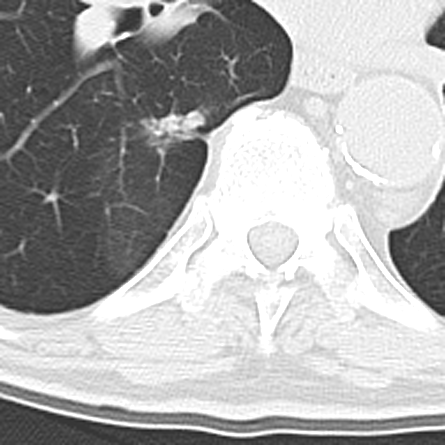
Chest CT, transverse slice, magnified, lung window settings.
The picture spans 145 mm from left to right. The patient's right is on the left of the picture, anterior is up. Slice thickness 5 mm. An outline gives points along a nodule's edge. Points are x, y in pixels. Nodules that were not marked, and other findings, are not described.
Findings: Nodule in the lung, about 1.6 x 0.9 cm. Its edge follows 204,116 188,113 179,118 164,120 159,126 159,132 170,140 189,140 204,125.